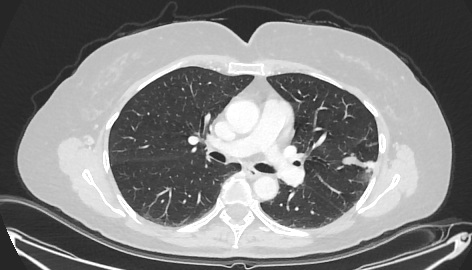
CT of the lungs, transverse slice through the mid lungs, lung window (level -500, width 1500 HU).
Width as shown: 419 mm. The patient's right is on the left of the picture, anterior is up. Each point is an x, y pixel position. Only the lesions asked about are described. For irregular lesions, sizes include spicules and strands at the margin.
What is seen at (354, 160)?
Solid mass in the left mid lung, about 31 by 18 mm.